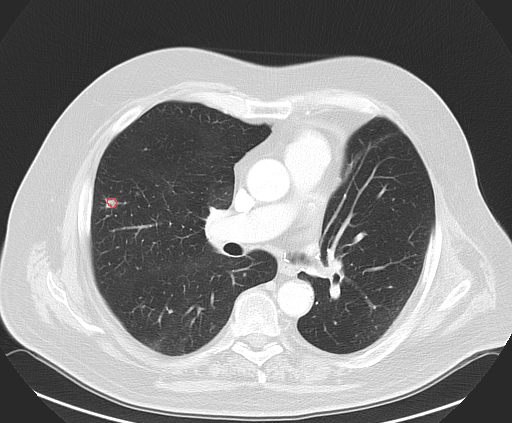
Chest CT, axial image, lung window (level -550, width 1400 HU).
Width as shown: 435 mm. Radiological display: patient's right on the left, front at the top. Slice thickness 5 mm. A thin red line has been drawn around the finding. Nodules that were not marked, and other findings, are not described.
This slice shows a nodule of about 7 mm in the right lung.